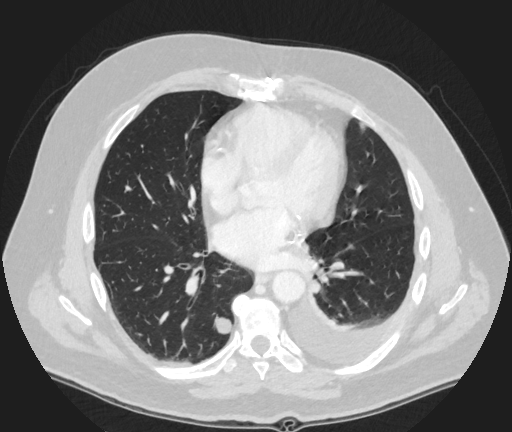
CT of the chest with intravenous contrast, axial slice, lung window settings.
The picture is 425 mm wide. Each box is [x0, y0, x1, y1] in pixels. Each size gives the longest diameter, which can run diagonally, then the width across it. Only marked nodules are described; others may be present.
FINDINGS: This slice shows a solid pulmonary nodule of about 17 x 15 mm in the right lung, posteriorly. It lies within [216, 318, 231, 334].